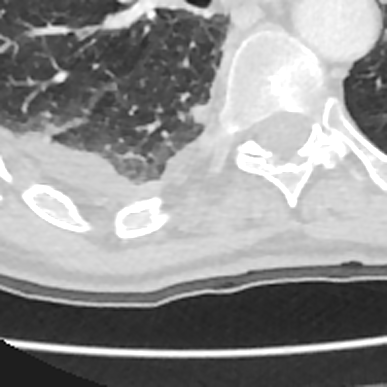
CT of the lungs, series of four magnified axial images, cranial to caudal, lung window settings.
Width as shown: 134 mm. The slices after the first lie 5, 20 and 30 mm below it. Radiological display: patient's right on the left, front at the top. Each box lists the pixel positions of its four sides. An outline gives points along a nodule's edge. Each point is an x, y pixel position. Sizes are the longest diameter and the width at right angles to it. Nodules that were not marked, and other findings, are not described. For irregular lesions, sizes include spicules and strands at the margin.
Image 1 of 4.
This slice shows a solid lesion of about 0.9 x 0.7 cm in the lung. Location on the image: left=191, top=100, right=211, bottom=125.
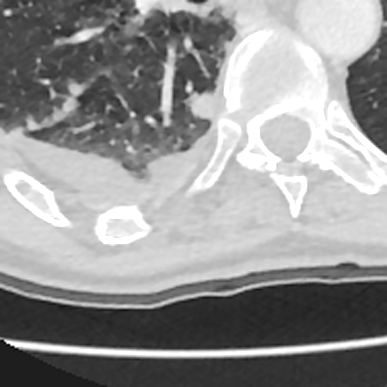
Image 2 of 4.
At least two nodules are seen on this slice. (1) 2.5 x 0.9 cm cluster of touching nodules or irregular nodule, outline (85, 87) (72, 81) (72, 95) (64, 107) (57, 110) (52, 119) (47, 117) (40, 125) (29, 118) (27, 130) (35, 133) (58, 120) (63, 120) (67, 114) (77, 110) (78, 97). (2) Solid lesion, 1.2 x 1.1 cm, within left=189, top=89, right=213, bottom=122.
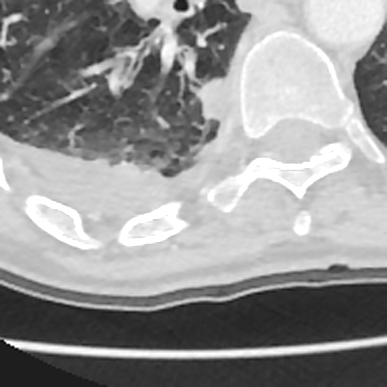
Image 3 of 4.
Solid lesion in the lung, about 1.6 x 1.0 cm. It lies within left=194, top=78, right=223, bottom=122.
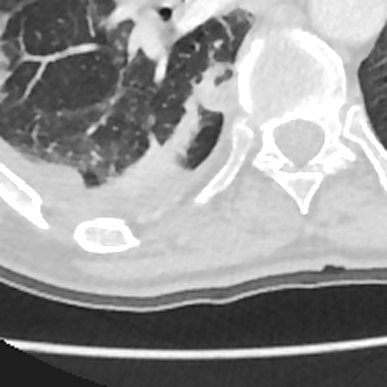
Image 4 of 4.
There is an irregular mass or group of merging nodules in the lung, measuring about 3.8 x 1.6 cm. Outline: (227, 64) (213, 66) (198, 82) (191, 82) (185, 114) (161, 145) (181, 162) (188, 161) (201, 129) (198, 107) (221, 114) (232, 100) (236, 77).
Impression: These slices show multiple lesions.